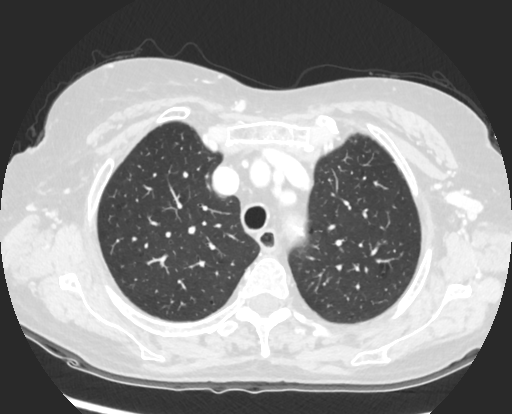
CT of the chest, series of six axial images, cranial to caudal, lung window (level -550, width 1400 HU).
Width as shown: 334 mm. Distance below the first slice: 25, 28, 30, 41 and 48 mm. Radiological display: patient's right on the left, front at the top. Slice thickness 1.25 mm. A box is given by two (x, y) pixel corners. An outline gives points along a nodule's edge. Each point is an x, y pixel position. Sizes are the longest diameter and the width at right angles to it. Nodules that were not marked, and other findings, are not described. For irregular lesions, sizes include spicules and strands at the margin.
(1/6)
No marked nodule on this slice.
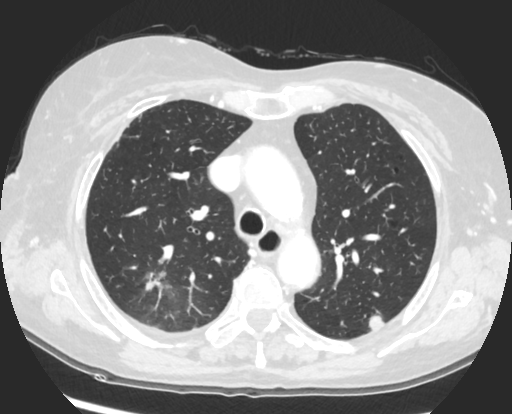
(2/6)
This slice shows two pulmonary nodules. (1) Solid nodule, 0.6 x 0.5 cm, in the right lung, posterior, within (146, 282)-(154, 289). (2) Solid nodule, 1.0 x 0.9 cm, in the upper zone of the left lung, posterior, outline (369, 321) (369, 326) (372, 329) (378, 329) (384, 325) (380, 317) (373, 317).
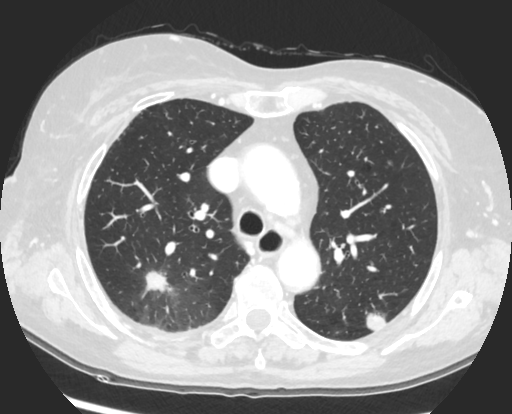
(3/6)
This slice shows two pulmonary nodules. (1) 2.0 x 1.4 cm solid nodule in the right lung, posterior, surrounded by aerated lung, outline (147, 274) (146, 278) (149, 291) (164, 292) (166, 290) (172, 290) (172, 288) (167, 285) (168, 282) (166, 277) (161, 276) (155, 271) (151, 271). (2) 1.3 x 1.2 cm solid nodule in the upper zone of the left lung, posterior, outline (368, 317) (368, 327) (372, 330) (381, 328) (386, 324) (385, 318) (383, 316) (371, 314).
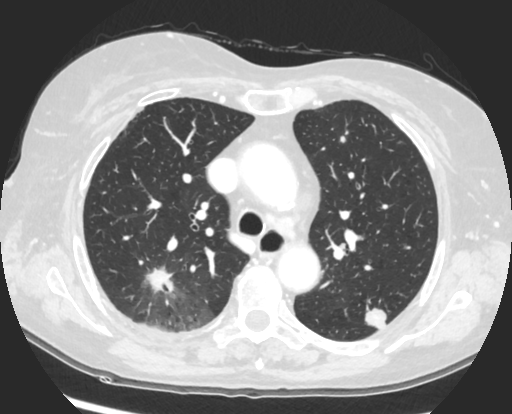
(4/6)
Three nodules are seen on this slice. (1) Solid nodule, 2.0 x 1.7 cm, in the right lung, posteriorly, away from the chest wall, outline (146, 275) (151, 288) (154, 291) (159, 291) (163, 284) (167, 287) (168, 292) (173, 290) (174, 284) (169, 279) (171, 274) (169, 274) (164, 268) (157, 268) (152, 273). (2) Solid nodule, 0.4 x 0.4 cm, in the left upper zone, anteriorly, at (343, 139). (3) 1.6 x 1.3 cm solid nodule in the upper zone of the left lung, posteriorly, against the costal pleura, outline (366, 314) (365, 323) (367, 325) (377, 328) (382, 328) (387, 325) (384, 322) (386, 315) (379, 309) (370, 311).
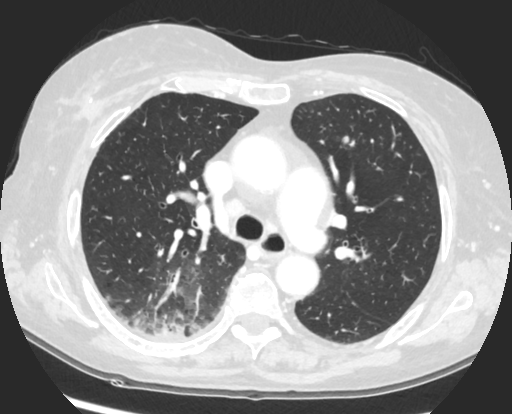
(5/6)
Solid nodule in the upper zone of the left lung, anterior, about 0.5 x 0.4 cm. This slice passes near its lower edge. Position: (346, 139).
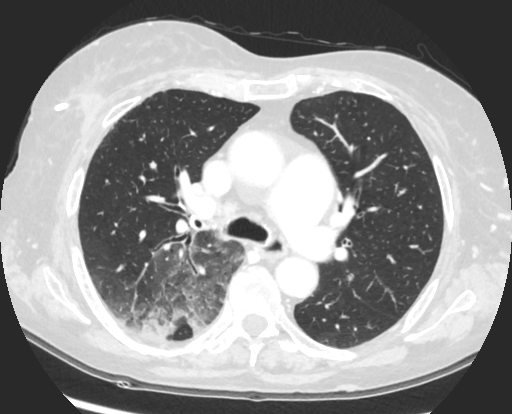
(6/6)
There is a solid nodule in the left lung, posterior, measuring about 0.6 x 0.4 cm. Location on the image: (348, 274)-(354, 281).
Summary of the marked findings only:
These slices show four nodules in both lungs.